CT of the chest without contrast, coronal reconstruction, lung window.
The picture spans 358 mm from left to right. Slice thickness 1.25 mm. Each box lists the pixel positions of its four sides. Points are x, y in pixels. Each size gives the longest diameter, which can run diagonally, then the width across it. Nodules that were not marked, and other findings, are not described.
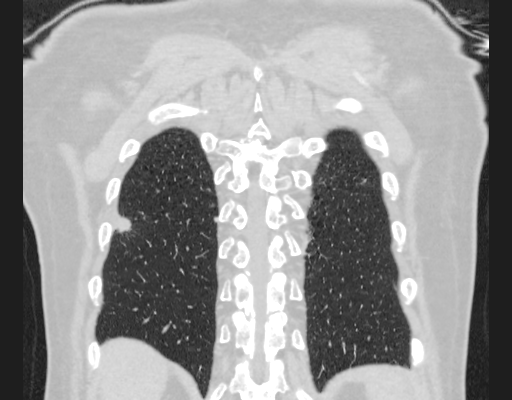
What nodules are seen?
There are two pulmonary nodules on this plane. (1) 13 by 13 mm solid nodule in the right lung, within left=115, top=216, right=131, bottom=233. (2) Nodule, 4 mm, in the right lung, at (215, 218).